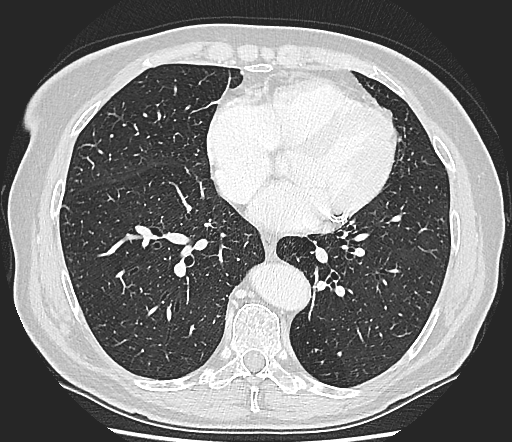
Chest CT with intravenous contrast, whole-chest slice followed by magnified views.
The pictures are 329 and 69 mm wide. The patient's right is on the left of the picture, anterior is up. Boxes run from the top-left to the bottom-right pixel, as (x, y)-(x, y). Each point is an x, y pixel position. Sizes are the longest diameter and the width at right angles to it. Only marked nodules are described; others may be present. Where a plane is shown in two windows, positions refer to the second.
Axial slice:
There is a pulmonary nodule in the left lower lobe, posterior, surrounded by aerated lung, measuring about 0.4 x 0.3 cm. Position: (339, 354).
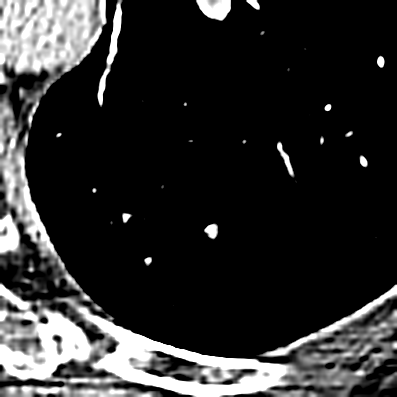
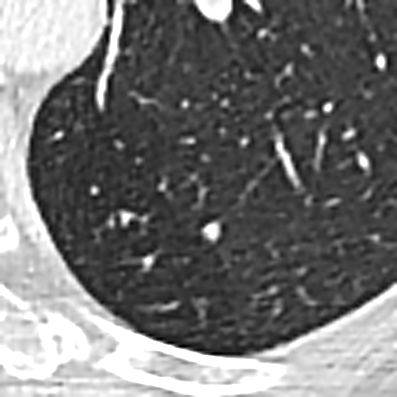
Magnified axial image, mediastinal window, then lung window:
There is a pulmonary nodule in the left lower lobe, surrounded by aerated lung, measuring about 0.4 x 0.3 cm. It lies within (202, 222)-(220, 242).
Summary: Pulmonary nodule in the left lower lobe. It measures 0.4 x 0.3 cm on its widest slice and 3 mm from top to bottom, volume about 26 mm³.